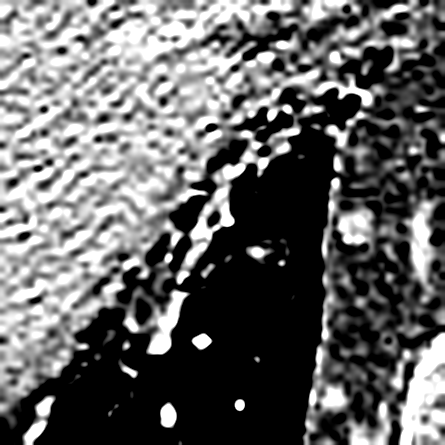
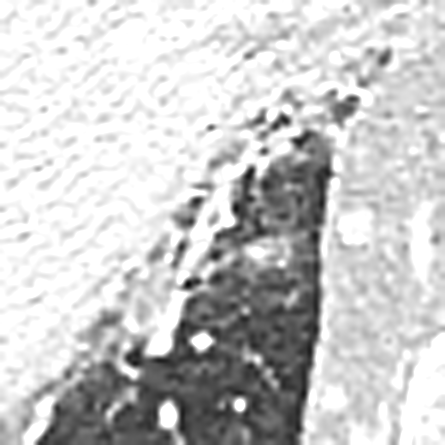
CT of the chest, targeted axial image, shown in a soft-tissue window and a lung window.
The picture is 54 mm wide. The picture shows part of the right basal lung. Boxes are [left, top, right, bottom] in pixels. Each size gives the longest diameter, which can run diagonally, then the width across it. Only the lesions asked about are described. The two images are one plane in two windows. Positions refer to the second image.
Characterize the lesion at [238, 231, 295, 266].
Nodule in the right basal zone, about 7 by 4 mm.